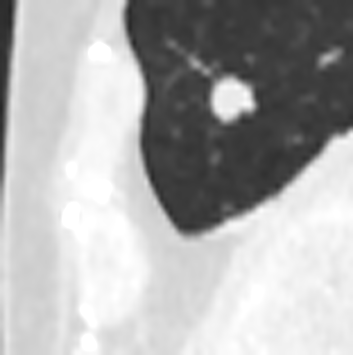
Chest CT, magnified sagittal reformatted image, lung window (level -550, width 1400 HU).
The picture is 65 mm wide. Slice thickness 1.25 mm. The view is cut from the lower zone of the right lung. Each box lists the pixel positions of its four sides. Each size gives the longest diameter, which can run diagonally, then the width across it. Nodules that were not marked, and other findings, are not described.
Findings: A round solid pulmonary nodule is seen in the right lower lung; it measures about 9 mm on this plane. It is of uniform soft-tissue density and hides the vessels within it. Its bounding box is left=213, top=75, right=256, bottom=122.
IMPRESSION: Solid pulmonary nodule in the right lower zone, 9 mm.